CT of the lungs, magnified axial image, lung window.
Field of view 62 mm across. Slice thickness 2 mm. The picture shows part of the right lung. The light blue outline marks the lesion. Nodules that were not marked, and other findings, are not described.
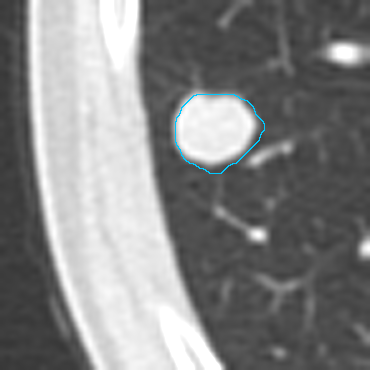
On this image: A round solid nodule is seen in the right lung, subpleural; it measures about 14 by 13 mm on this slice.
Impression: 14 mm solid nodule in the right lung.